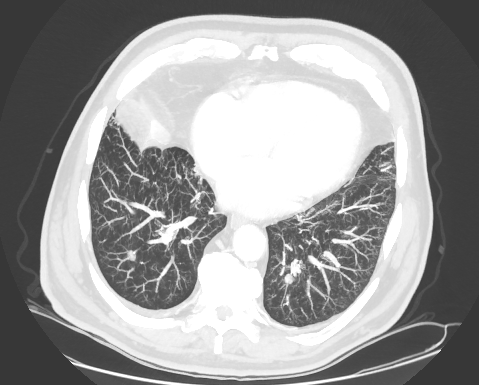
Thoracic CT, axial maximum intensity projection, 12 mm slab, lung window settings.
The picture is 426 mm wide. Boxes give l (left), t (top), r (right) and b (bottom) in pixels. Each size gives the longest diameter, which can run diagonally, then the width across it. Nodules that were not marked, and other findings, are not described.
- Findings: There are two pulmonary nodules on this projection. (1) 1.2 x 0.8 cm solid nodule in the right lower lobe, posterior, within l=128, t=250, r=136, b=261. (2) Solid nodule, 1.1 x 1.0 cm, in the left lower lobe, posterior, within l=284, t=273, r=295, b=284.
- Impression: Multiple pulmonary nodules in both lungs, up to 1.2 cm here.